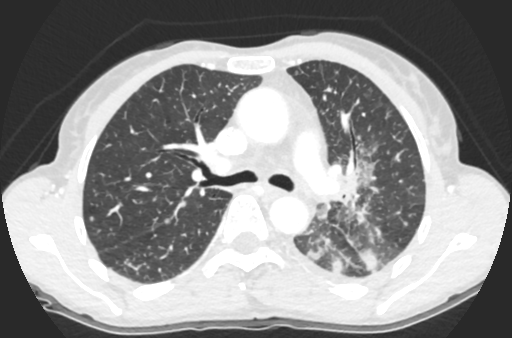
Thoracic CT, contrast-enhanced, transverse slice, lung window (level -550, width 1400 HU).
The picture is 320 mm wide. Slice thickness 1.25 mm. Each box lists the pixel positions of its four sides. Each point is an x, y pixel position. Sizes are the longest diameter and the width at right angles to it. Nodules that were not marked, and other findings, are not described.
This slice shows four pulmonary nodules. (1) Nodule, 3 mm, in the right lung, close to the pleura, at (92, 218). (2) 7 by 4 mm lesion in the left lung, posterior, within left=310, top=252, right=320, bottom=259. (3) 8 mm lesion in the left lung, posterior, within left=332, top=260, right=343, bottom=272. (4) Lesion, 14 by 11 mm, in the left lung, posteriorly, within left=358, top=248, right=376, bottom=270.